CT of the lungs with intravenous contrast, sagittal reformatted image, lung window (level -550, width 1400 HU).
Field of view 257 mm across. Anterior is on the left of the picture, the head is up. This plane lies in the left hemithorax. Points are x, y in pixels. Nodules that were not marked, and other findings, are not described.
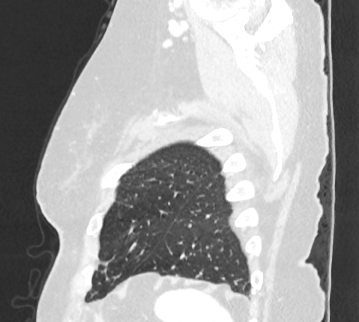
A pulmonary nodule is seen in the left lower lobe; it measures about 4 mm on this plane. It lies at (207, 216).